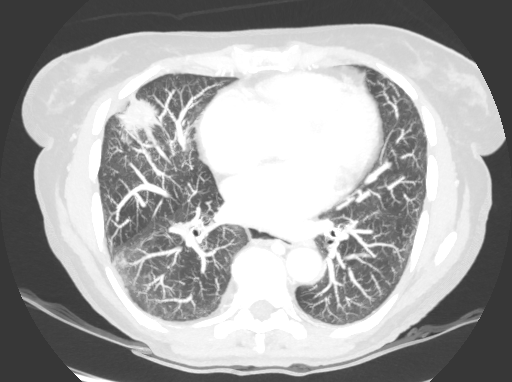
CT of the lungs, contrast-enhanced, axial MIP over 10 mm, lung window (level -600, width 1500 HU).
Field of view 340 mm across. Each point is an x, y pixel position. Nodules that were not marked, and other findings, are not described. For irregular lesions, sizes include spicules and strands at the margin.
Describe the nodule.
This projection shows a lobulated or irregular solid nodule of about 32 by 25 mm in the lower zone of the right lung, anterior.
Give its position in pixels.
Location on the image: (139, 114).